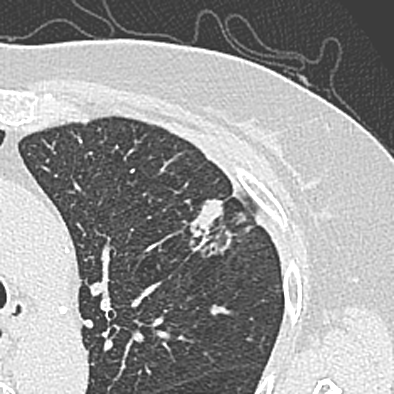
Thoracic CT, series of six magnified axial images, cranial to caudal, lung window.
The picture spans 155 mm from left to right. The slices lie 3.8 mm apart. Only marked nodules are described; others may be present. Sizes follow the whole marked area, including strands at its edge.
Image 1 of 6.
This slice shows a solid mass of about 14 by 9 mm in the lung.
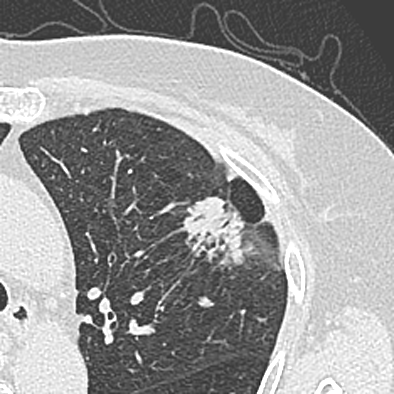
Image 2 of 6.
A solid mass is seen in the lung; it measures about 28 by 21 mm on this slice.
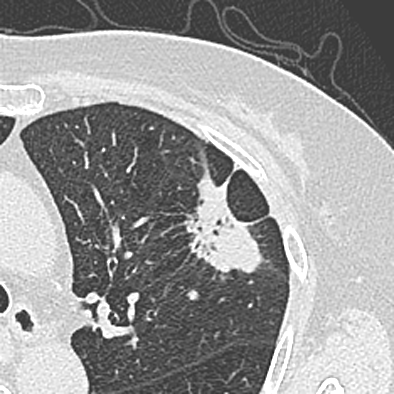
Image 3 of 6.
This slice shows a solid mass of about 42 by 25 mm in the lung.
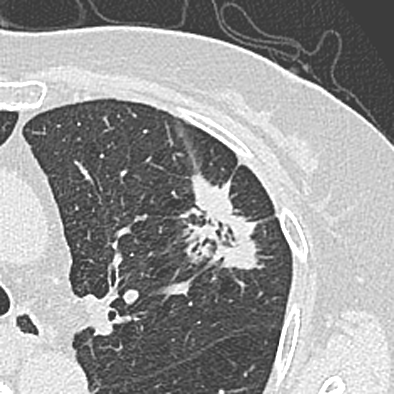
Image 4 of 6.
Solid mass in the lung, about 41 by 23 mm.
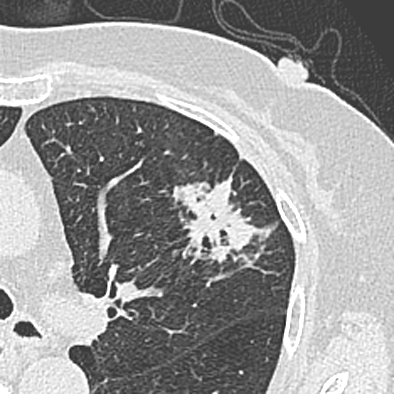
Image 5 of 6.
A lobulated or irregular solid mass is seen in the lung; it measures about 36 by 34 mm on this slice.
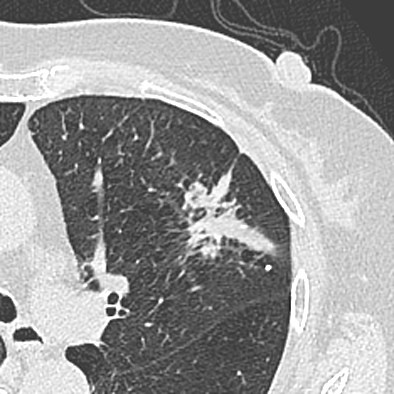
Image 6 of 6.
Solid mass in the lung, about 43 by 32 mm.
Summary: Solid mass in the lung, up to 43 mm on these images.